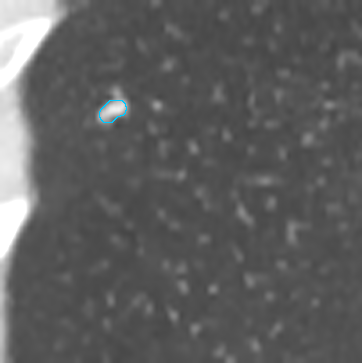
Thoracic CT, sagittal reconstruction, magnified, lung window settings.
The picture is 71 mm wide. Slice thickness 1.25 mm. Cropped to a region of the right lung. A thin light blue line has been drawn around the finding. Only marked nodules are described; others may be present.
FINDINGS: This plane shows a solid nodule of about 5 x 3 mm in the right lung.